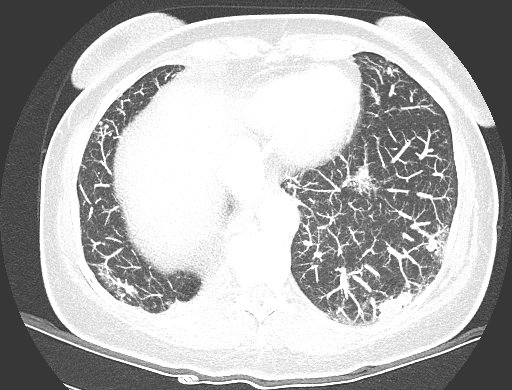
CT of the chest, 8 mm axial MIP, lung window (level -600, width 1500 HU).
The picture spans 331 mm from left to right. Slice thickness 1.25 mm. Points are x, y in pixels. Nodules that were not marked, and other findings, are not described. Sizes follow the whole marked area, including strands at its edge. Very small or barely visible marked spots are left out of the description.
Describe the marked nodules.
This projection shows at least six nodules. (1) Irregular nodule or cluster of touching nodules, 15 x 10 mm, in the basal zone of the right lung, posterior, at (129, 289). (2) Nodule, 6 x 4 mm, in the basal zone of the left lung, at (306, 243). (3) 13 x 9 mm nodule in the left basal zone, at (363, 175). (4) Solid nodule, 29 x 14 mm, in the left basal lung, posteriorly, at (388, 310). (5) 5 mm solid nodule in the lower zone of the left lung, posteriorly, at (407, 285). (6) 15 x 14 mm cluster of touching nodules or irregular nodule in the left lower lung, at (432, 246).